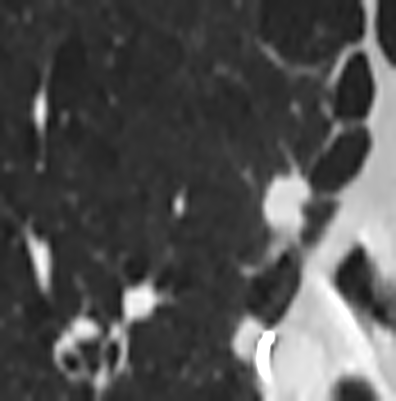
Thoracic CT, magnified coronal reconstruction, lung window settings.
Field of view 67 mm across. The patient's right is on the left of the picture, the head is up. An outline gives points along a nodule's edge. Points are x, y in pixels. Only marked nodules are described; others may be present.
There are two pulmonary nodules on this plane. (1) 7 x 4 mm nodule, outline (256, 320) (244, 320) (235, 338) (240, 355) (253, 352) (261, 333). (2) Solid nodule, 11 x 8 mm, outline (301, 171) (285, 171) (266, 187) (266, 228) (298, 227) (312, 196).